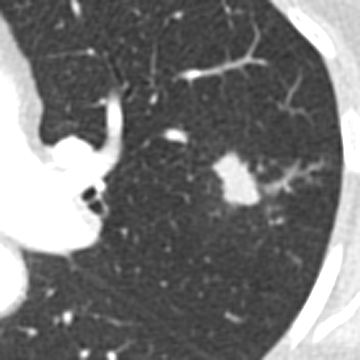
Thoracic CT, targeted axial slice, lung window (level -550, width 1400 HU).
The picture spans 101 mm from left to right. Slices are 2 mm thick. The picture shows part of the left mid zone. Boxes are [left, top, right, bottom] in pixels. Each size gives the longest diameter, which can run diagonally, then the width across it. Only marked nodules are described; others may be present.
Solid nodule in the mid zone of the left lung, about 1.6 x 1.0 cm. Position: [215, 158, 259, 204].